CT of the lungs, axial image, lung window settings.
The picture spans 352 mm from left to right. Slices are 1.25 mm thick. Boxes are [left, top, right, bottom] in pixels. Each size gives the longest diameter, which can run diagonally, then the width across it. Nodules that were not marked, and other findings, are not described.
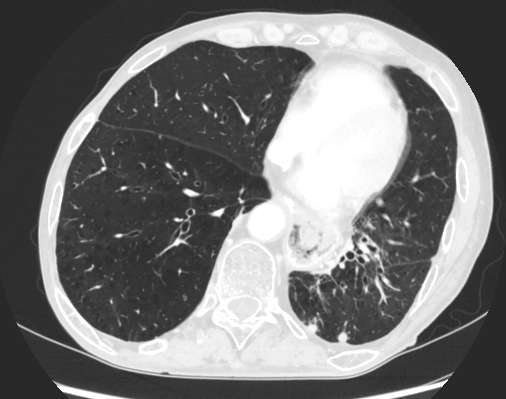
At least two nodules are seen on this slice. (1) Cluster of touching nodules or irregular nodule, 1.2 x 0.8 cm, in the left lung, posteriorly, within [307, 317, 318, 333]. (2) 0.8 x 0.7 cm solid nodule in the left lung, posteriorly, abutting the pleura, within [338, 332, 347, 342].